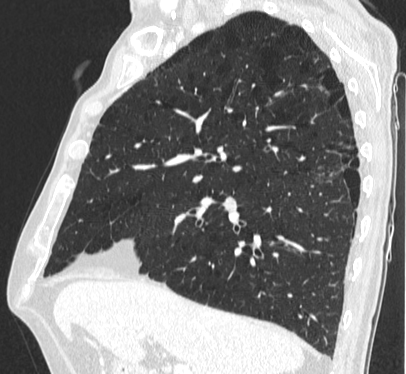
Chest CT, sagittal reconstruction, lung window (level -550, width 1400 HU).
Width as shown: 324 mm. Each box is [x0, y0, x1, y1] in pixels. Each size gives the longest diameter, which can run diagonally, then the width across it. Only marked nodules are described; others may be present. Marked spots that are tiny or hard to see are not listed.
Description: This plane shows an ovoid solid nodule of about 12 by 9 mm in the mid lung. Location on the image: [224, 196, 237, 209].
Summary: 12 mm solid nodule in the mid lung.